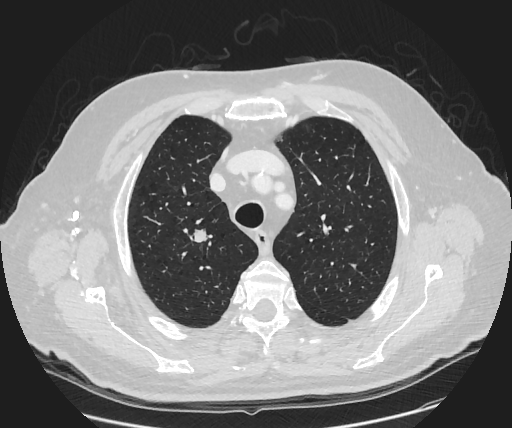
CT of the lungs, whole-chest slice followed by magnified views.
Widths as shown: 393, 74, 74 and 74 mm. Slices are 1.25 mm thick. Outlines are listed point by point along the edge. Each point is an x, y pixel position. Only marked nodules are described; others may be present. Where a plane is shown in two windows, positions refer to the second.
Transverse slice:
This slice shows a solid nodule of about 13 by 13 mm in the right upper lobe, surrounded by aerated lung. Outline: (205, 228) (201, 230) (195, 229) (194, 240) (196, 242) (203, 242) (207, 240) (208, 237).
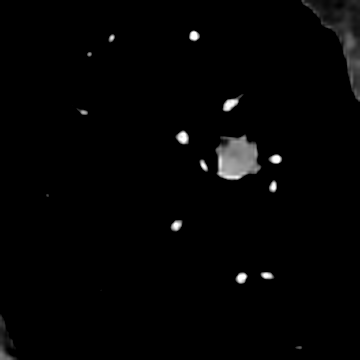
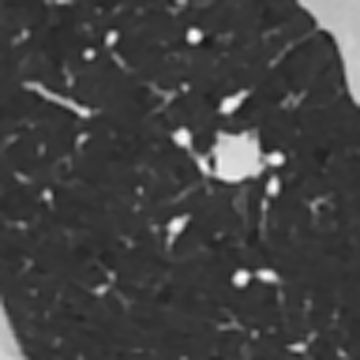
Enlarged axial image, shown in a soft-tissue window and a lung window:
Solid nodule in the right upper lobe, surrounded by aerated lung, about 13 by 13 mm. It is of soft-tissue attenuation, about 30 HU. Outline: (257, 128) (241, 135) (218, 133) (214, 174) (222, 182) (247, 183) (265, 174) (269, 163).
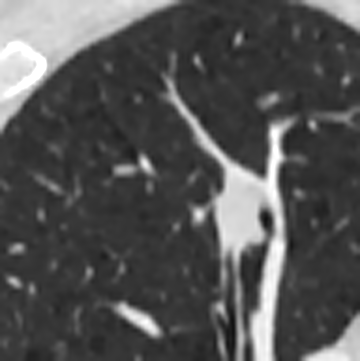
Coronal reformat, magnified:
This plane shows a solid nodule of about 18 by 12 mm in the right upper lobe. Its outline runs through (227, 166) (213, 199) (219, 244) (225, 253) (247, 253) (266, 237) (265, 194) (259, 176) (244, 166).
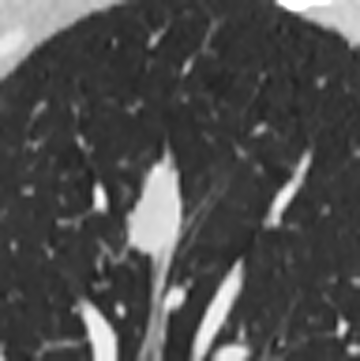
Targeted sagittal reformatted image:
This plane shows a solid nodule of about 19 by 12 mm in the right upper lobe. Its edge follows (173, 166) (152, 166) (143, 174) (143, 191) (128, 217) (128, 245) (142, 253) (159, 252) (181, 233) (183, 178).
Summary: Solid nodule in the right upper lobe. It measures 13 by 13 mm on its widest slice and 18 mm from top to bottom, volume about 1.3 mL.